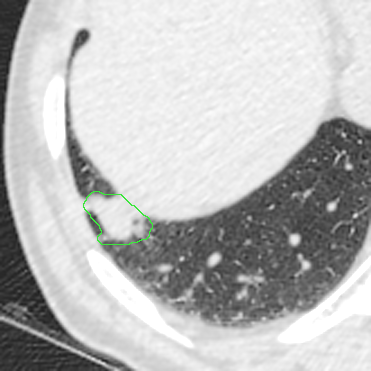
CT of the lungs, targeted axial image, lung window (level -550, width 1400 HU).
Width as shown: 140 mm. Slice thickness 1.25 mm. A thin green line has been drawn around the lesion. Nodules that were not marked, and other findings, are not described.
Findings: This slice shows a solid nodule of about 26 x 18 mm in the lung. It is dense throughout, with no ground-glass part.